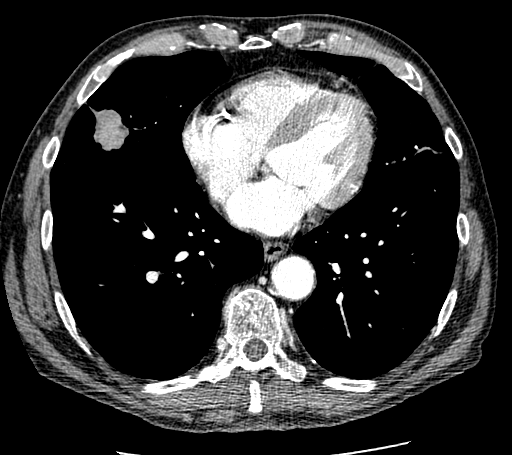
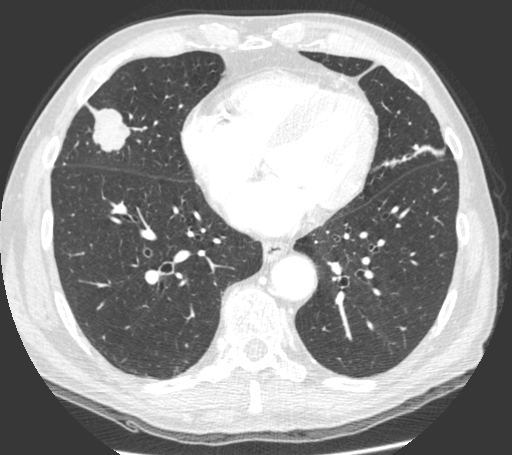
CT of the chest, axial slice at the level of the lower lung zones, shown in a soft-tissue window and a lung window.
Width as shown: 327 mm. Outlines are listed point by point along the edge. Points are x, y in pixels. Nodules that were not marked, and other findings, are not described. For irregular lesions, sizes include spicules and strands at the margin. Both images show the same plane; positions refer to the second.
Findings: Irregularly shaped solid mass in the right lower lung, anterior, close to the pleura, about 33 x 23 mm. On the soft-tissue window it remains visible, about 90 HU. It lies about 3 mm from the chest wall pleura. Its outline runs through (89, 106) (96, 117) (96, 129) (93, 135) (95, 141) (99, 142) (105, 150) (119, 148) (128, 134) (128, 128) (122, 124) (119, 114) (111, 109) (104, 109) (98, 112).
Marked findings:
Solid mass in the lower zone of the right lung, 33 mm.